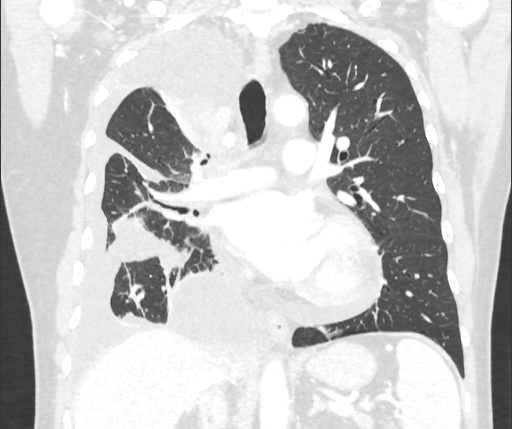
CT of the lungs, coronal reformat, lung window settings.
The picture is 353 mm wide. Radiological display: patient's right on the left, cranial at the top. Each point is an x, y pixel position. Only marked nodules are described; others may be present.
Description: Solid mass in the right upper lobe, about 55 x 34 mm. Position: (197, 119).
Conclusion: 55 mm solid mass in the right upper lobe.